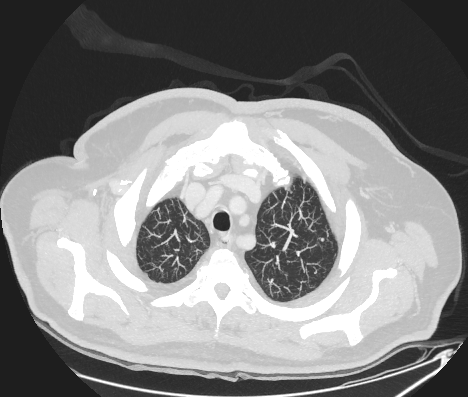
Thoracic CT with intravenous contrast, axial MIP over 11 mm, lung window.
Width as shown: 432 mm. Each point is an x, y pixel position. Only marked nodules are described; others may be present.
This projection shows a nodule of about 4 mm in the left upper lobe. Position: (322, 239).